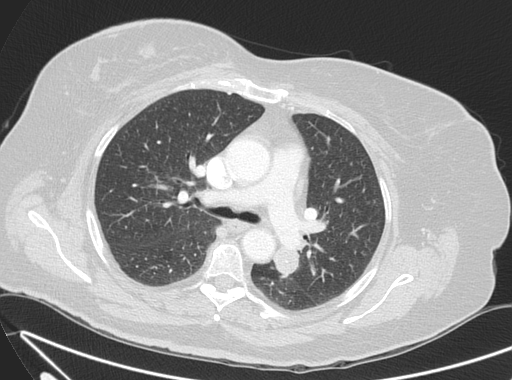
Chest CT, whole-chest slice followed by magnified views.
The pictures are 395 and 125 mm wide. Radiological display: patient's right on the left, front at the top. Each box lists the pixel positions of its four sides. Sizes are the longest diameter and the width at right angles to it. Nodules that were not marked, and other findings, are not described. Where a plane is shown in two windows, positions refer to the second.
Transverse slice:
This slice shows a solid nodule of about 2.5 x 2.1 cm in the left lung, posterior. Position: left=273, top=246, right=299, bottom=278.
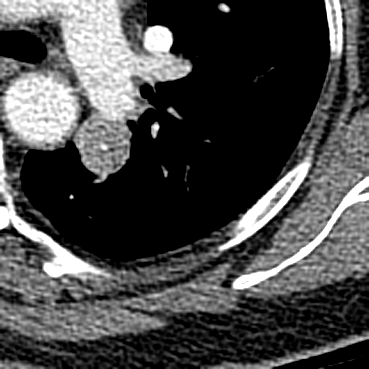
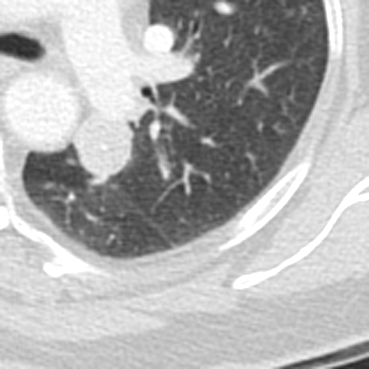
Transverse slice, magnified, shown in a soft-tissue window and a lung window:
At this level it is about 2.5 x 2.1 cm. On the soft-tissue window it remains visible, about 50 HU. Its bounding box is left=73, top=112, right=133, bottom=186.
Conclusion: Solid nodule in the left lung, up to 2.5 cm on these images.